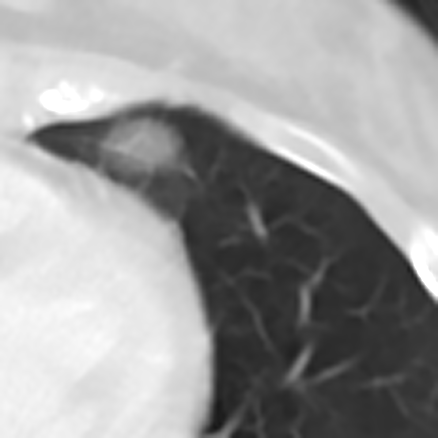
Chest CT, targeted transverse slice, lung window.
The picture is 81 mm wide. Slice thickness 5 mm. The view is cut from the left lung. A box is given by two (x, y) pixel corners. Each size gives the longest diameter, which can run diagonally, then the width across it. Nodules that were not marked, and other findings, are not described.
FINDINGS: An ovoid solid pulmonary nodule is seen in the left lung; it measures about 16 by 10 mm on this slice. Location on the image: (102, 121)-(184, 173).